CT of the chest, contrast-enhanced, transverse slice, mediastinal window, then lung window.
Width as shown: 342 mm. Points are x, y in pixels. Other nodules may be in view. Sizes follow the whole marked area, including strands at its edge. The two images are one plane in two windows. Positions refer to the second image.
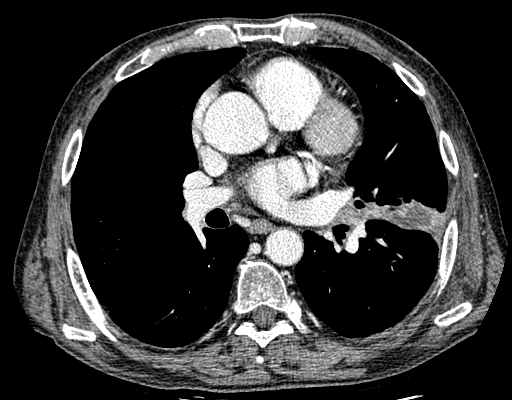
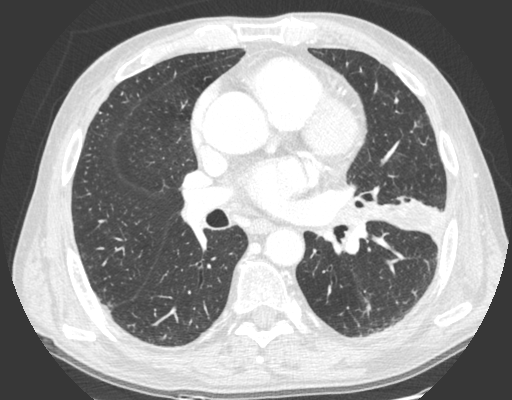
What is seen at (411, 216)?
Solid mass in the mid zone of the left lung, about 56 x 36 mm. It is of uniform soft-tissue density and hides the vessels within it. It is of soft-tissue attenuation, about 50 HU.